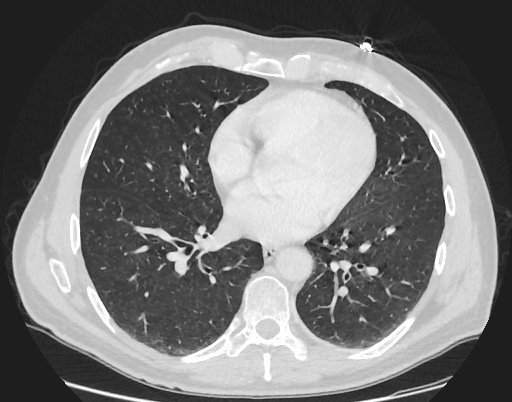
CT of the lungs, contrast-enhanced, series of six axial images, cranial to caudal, lung window settings.
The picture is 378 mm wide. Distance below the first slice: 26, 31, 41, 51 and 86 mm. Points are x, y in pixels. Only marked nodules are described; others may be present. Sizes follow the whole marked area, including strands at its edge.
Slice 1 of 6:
No nodule is marked on this slice.
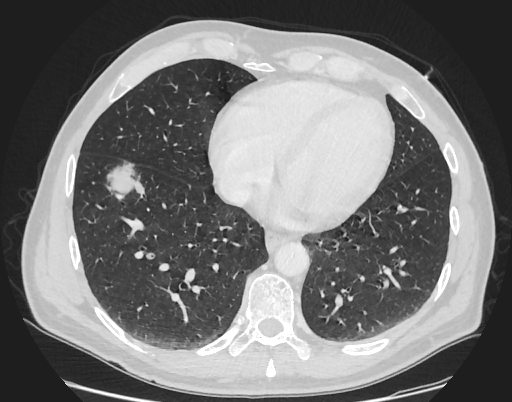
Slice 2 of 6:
A solid mass is seen in the lower zone of the right lung; it measures about 3.1 x 3.0 cm on this slice. It lies at (120, 183).
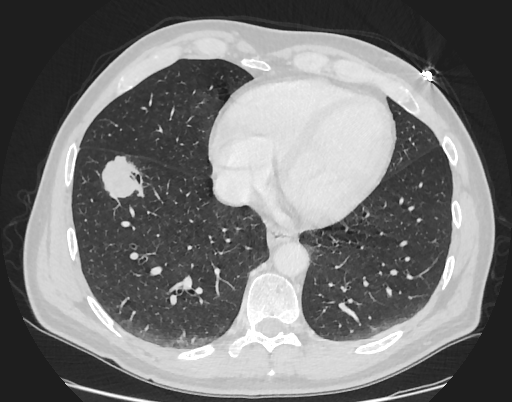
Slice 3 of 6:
At this level it is about 3.8 x 3.0 cm. Location on the image: (119, 176).
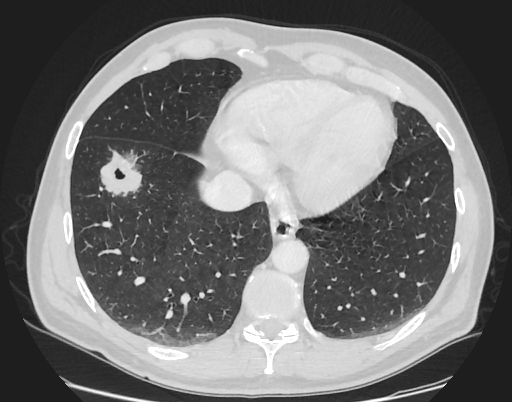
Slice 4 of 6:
It measures about 3.9 x 3.4 cm on this slice. It lies at (120, 179).
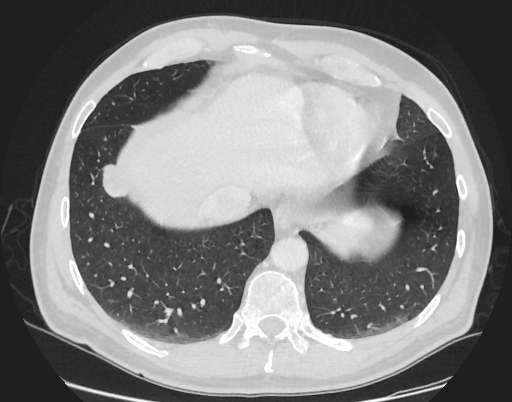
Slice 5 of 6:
About 2.7 x 1.7 cm here. It is larger on the slices above. Position: (113, 183).
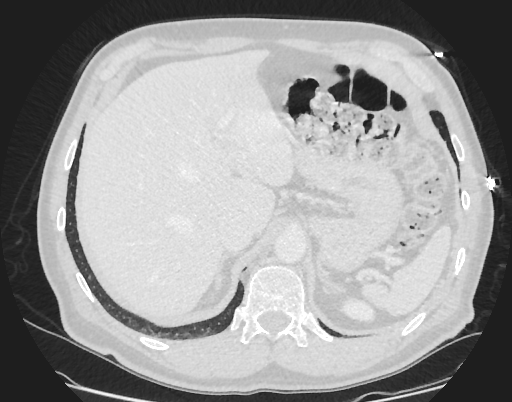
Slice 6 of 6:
No nodule is marked on this slice.
IMPRESSION: Solid mass in the right lower zone. It has a volume of about 20 mL and a craniocaudal extent of 35 mm.